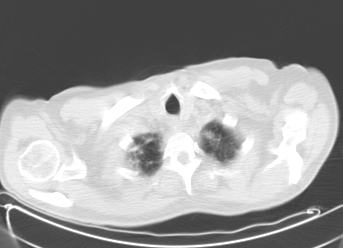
Thoracic CT, four axial slices from top to bottom, lung window.
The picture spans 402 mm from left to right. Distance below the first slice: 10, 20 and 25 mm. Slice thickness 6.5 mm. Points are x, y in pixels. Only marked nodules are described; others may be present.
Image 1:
No nodule is marked on this slice.
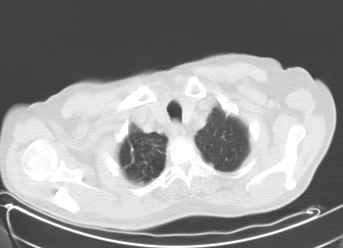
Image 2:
No nodule is marked on this slice.
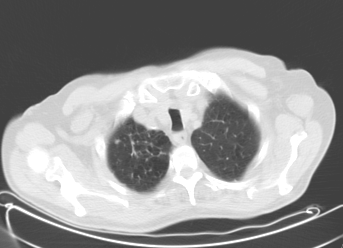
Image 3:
Oval nodule in the right apical lung, close to the pleura, about 8 by 6 mm. It lies about 8 mm from the chest wall pleura. It lies at (118, 141).
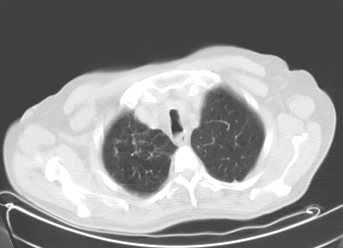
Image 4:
This slice shows a nodule of about 6 mm in the upper zone of the left lung, posterior. Location on the image: (235, 181).
IMPRESSION: These slices show two nodules, one in each lung.